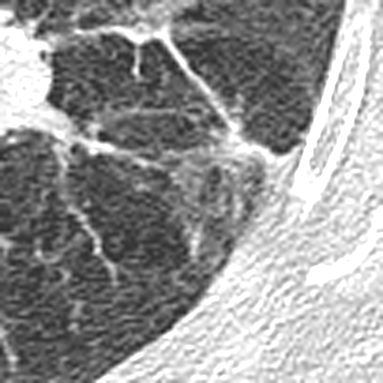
CT of the lungs, three magnified axial slices from top to bottom, lung window.
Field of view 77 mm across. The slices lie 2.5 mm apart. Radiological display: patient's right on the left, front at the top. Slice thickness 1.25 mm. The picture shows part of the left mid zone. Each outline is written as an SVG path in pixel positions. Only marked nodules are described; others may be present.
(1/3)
There is a solid nodule in the left mid zone, measuring about 12 by 9 mm. Its edge follows M210 153L218 167L232 172L268 155L246 132L232 126Z.
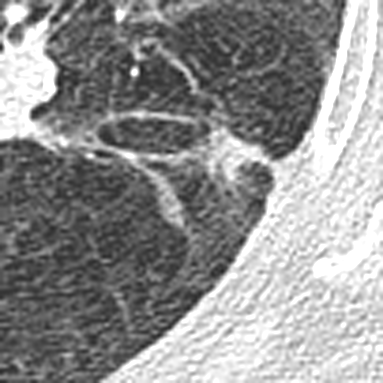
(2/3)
The nodule measures about 14 by 10 mm here. Its edge follows M203 174L234 182L246 168H267L273 160L267 150L253 143L217 135L203 163Z.
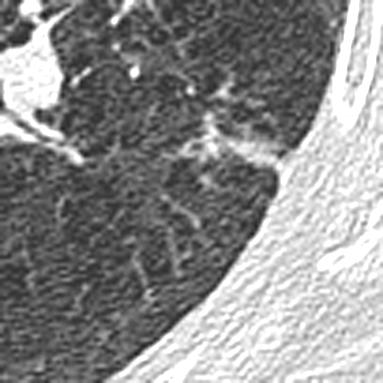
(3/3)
About 11 by 5 mm here. Its edge follows M229 145L254 168H271L280 156L278 150L257 143Z.
Conclusion: Solid nodule in the left mid lung, up to 14 mm on these images.